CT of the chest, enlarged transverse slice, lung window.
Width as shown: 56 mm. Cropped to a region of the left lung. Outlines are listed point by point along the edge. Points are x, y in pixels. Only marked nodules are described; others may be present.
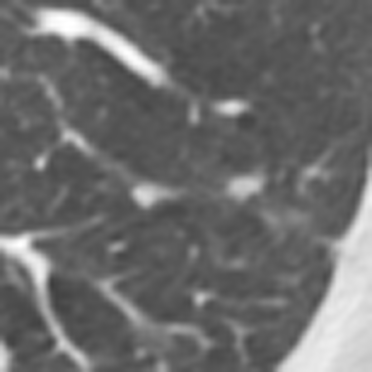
Lung nodule in the left lung, about 6 x 4 mm. Outline: 227,187 233,201 247,202 264,191 265,183 234,179.